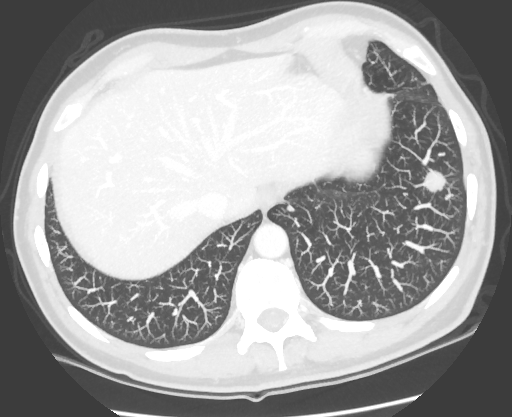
CT of the lungs, contrast-enhanced, axial maximum intensity projection, 8 mm slab, lung window.
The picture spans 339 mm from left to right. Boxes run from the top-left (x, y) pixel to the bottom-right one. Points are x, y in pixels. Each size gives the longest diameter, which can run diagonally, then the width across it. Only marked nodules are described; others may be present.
On this image: This projection shows two pulmonary nodules. (1) Nodule, 4 mm, in the left basal zone, at (290, 209). (2) 15 x 13 mm solid nodule in the left lower zone, within (424, 172) to (444, 190).
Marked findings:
Two pulmonary nodules in the left lung, the largest 15 mm on this projection.